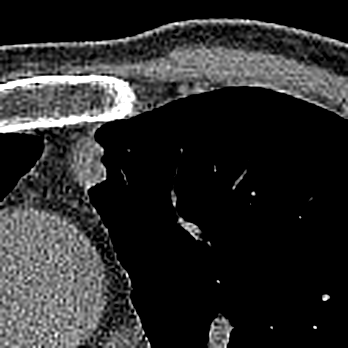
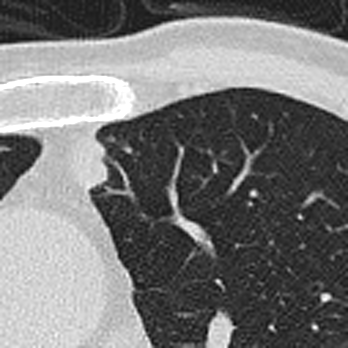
Chest CT, several views of one pulmonary nodule.
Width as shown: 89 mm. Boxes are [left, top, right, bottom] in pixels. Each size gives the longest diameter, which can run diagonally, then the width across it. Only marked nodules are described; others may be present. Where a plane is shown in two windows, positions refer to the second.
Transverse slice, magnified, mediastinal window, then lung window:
Solid pulmonary nodule, about 14 by 11 mm. On the soft-tissue window it remains visible, about 20 HU. Its bounding box is [71, 134, 107, 188].
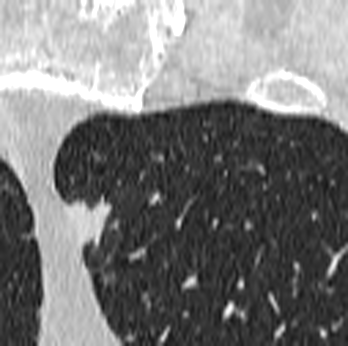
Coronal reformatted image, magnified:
This plane shows a solid pulmonary nodule of about 12 by 11 mm. It lies within [72, 200, 110, 238].
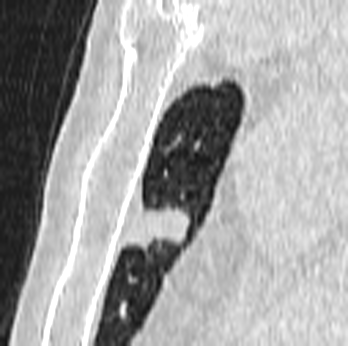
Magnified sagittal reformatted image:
A solid pulmonary nodule is seen; it measures about 16 by 10 mm on this plane. Position: [130, 205, 190, 248].
IMPRESSION: Solid pulmonary nodule, up to 16 mm on these images.